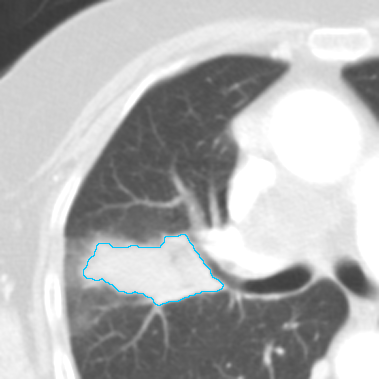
CT of the chest, magnified transverse slice, lung window settings.
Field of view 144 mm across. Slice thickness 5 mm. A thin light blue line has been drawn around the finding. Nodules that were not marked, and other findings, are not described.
Findings: An irregularly shaped solid mass is seen in the lung, in contact with the chest wall pleura; it measures about 52 x 27 mm on this slice.
Conclusion: Solid mass in the lung, 52 mm. A lung mass over 3 cm is treated as cancer until proven otherwise and usually needs PET/CT and tissue sampling.